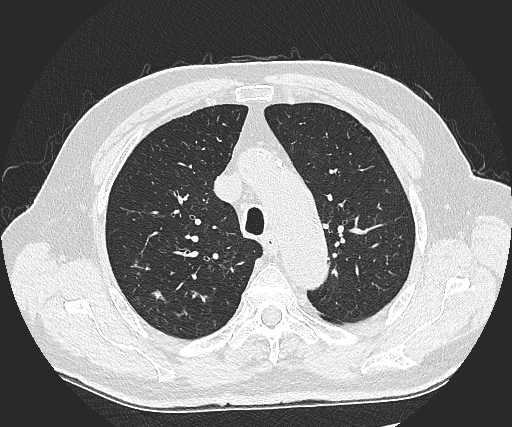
Thoracic CT, series of seven axial images, cranial to caudal, lung window settings.
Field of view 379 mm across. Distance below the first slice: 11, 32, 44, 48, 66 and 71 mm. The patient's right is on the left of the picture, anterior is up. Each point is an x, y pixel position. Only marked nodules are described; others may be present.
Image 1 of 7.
Nodule in the right upper zone, posterior, away from the chest wall, about 9 mm. It lies at (157, 295).
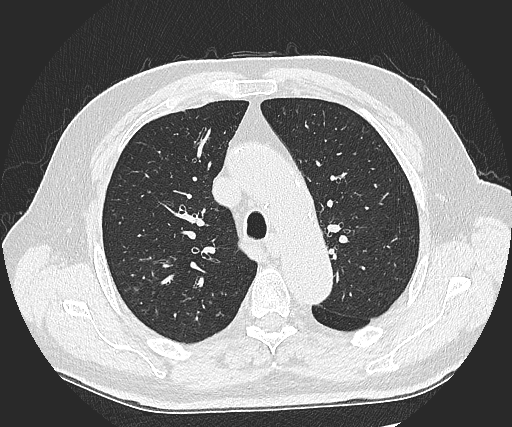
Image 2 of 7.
No nodule is marked on this slice.
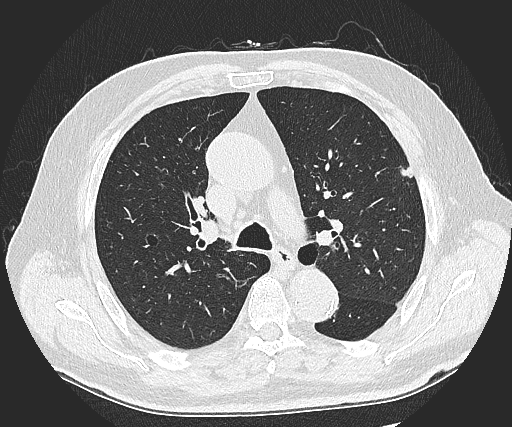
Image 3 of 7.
There is a solid nodule in the left lung, measuring about 8 by 6 mm. It is larger on the slices below. Position: (408, 173).
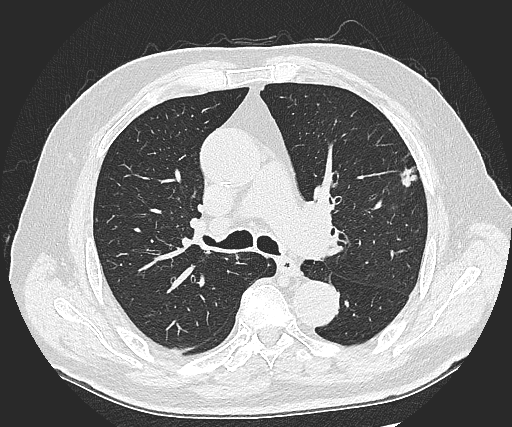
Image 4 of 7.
Solid nodule in the left lung, about 5 mm. Position: (406, 182).
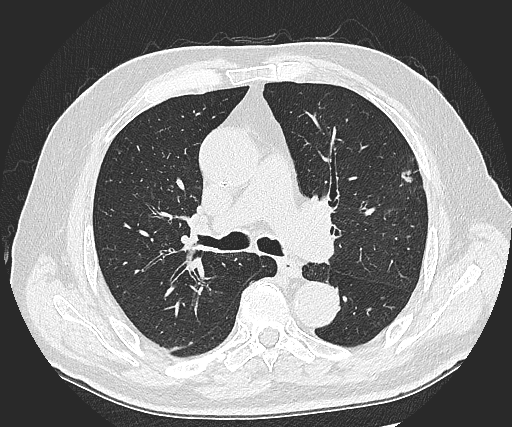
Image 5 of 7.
This slice shows a solid nodule of about 11 by 10 mm in the left lung. Position: (406, 176).
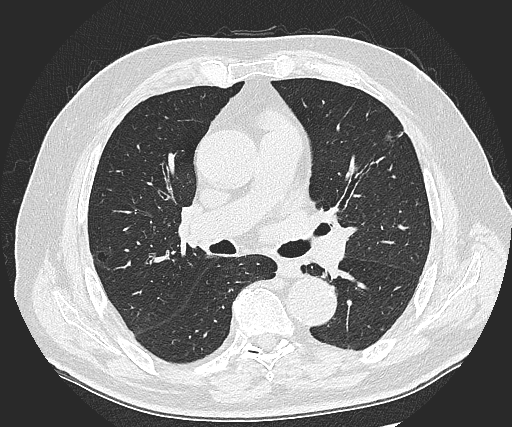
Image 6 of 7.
No marked nodule on this slice.
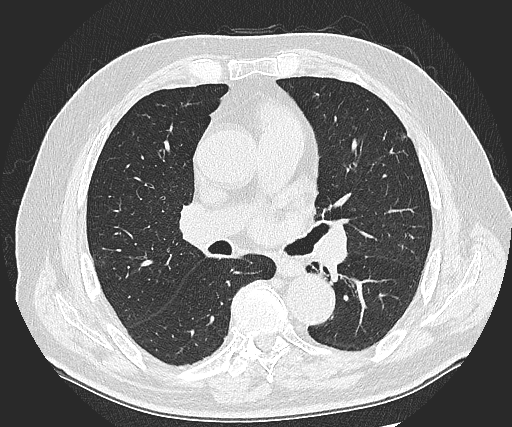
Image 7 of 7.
No nodule is recorded at this level.
Impression: These slices show three nodules in both lungs.